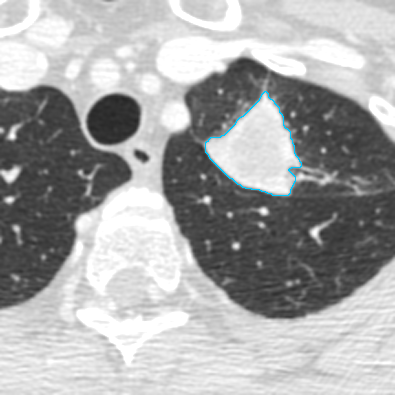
Thoracic CT, enlarged transverse slice, lung window.
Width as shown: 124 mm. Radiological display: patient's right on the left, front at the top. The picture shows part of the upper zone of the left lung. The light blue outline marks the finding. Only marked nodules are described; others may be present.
On this image: Solid lung mass in the left upper zone, about 32 by 28 mm.